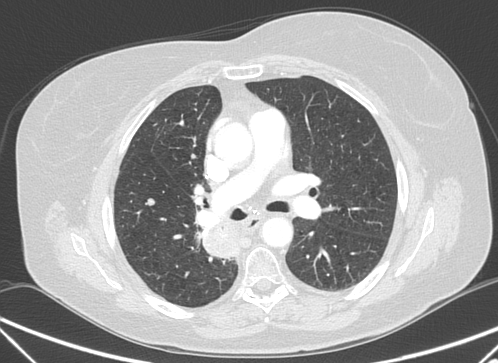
Chest CT, contrast-enhanced, whole-chest slice followed by magnified views.
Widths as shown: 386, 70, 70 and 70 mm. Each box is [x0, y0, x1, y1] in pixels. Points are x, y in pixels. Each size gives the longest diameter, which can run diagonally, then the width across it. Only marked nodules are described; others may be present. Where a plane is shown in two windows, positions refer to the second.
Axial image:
Two lesions are seen on this slice. (1) Nodule, 5 mm, in the right mid zone, away from the chest wall, at (150, 202). (2) 32 x 29 mm solid mass in the mid zone of the right lung, posteriorly, against the mediastinum or hilum, within [204, 222, 240, 258].
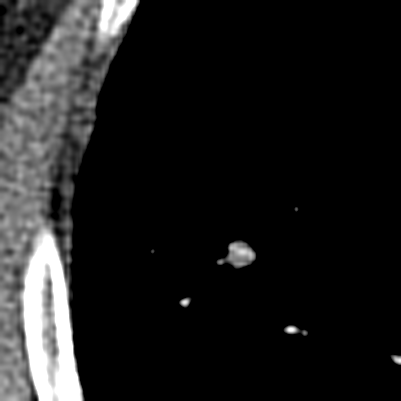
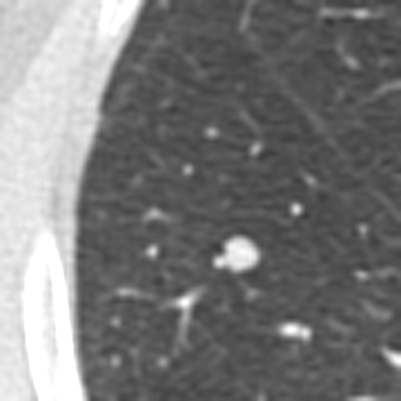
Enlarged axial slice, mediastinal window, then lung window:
A nodule is seen in the right mid lung, away from the chest wall; it measures about 5 mm on this slice. Its bounding box is [227, 245, 253, 269].
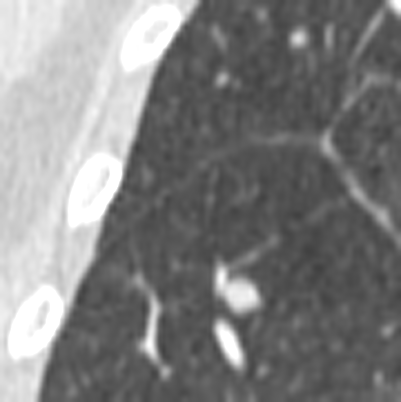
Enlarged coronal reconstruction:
A nodule is seen in the right mid lung; it measures about 6 mm on this plane. Location on the image: [228, 281, 252, 309].
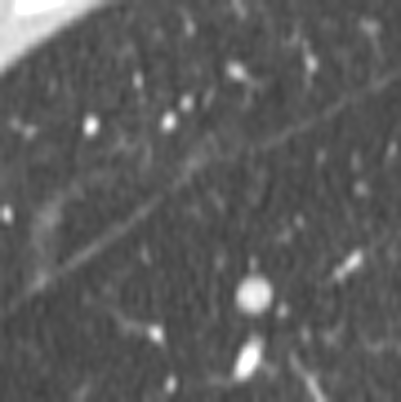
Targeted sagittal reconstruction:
Nodule in the right mid lung, about 6 mm. It lies within [244, 281, 266, 309].
Summary: These slices show two lesions in the right lung.